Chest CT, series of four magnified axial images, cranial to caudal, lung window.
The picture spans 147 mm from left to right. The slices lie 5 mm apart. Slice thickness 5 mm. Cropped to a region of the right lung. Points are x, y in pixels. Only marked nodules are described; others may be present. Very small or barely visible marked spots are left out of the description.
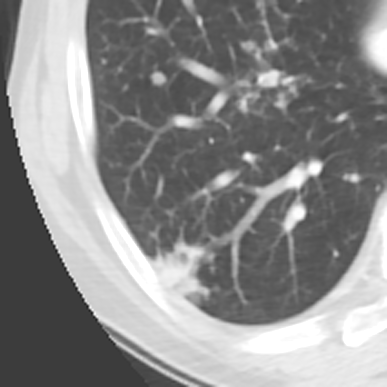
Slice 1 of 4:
There are two pulmonary nodules on this slice. (1) 7 by 5 mm lung nodule in the right lung, surrounded by aerated lung, at (160, 78). (2) 24 by 19 mm solid lung nodule in the right lung, in contact with the chest wall pleura, at (179, 269).
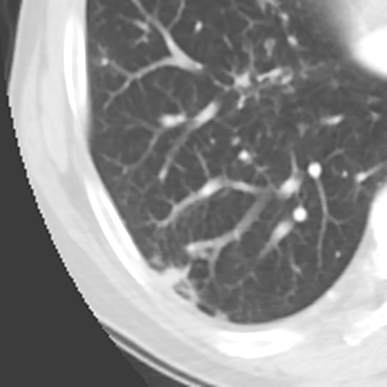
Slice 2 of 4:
A solid lung nodule is seen in the right lung; it measures about 9 by 7 mm on this slice. It lies at (174, 277).
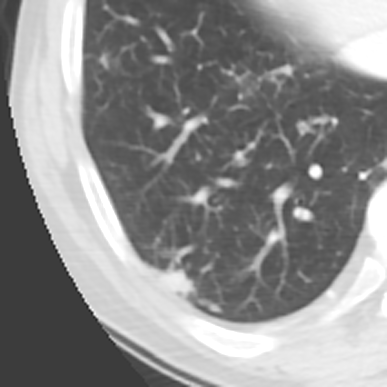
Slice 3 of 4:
This slice shows a solid lung nodule of about 14 by 8 mm in the right lung.
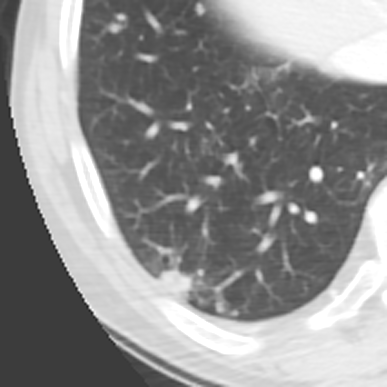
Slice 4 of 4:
This slice shows a solid lung nodule of about 14 by 9 mm in the right lung.
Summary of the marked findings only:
These slices show multiple nodules in the right lung.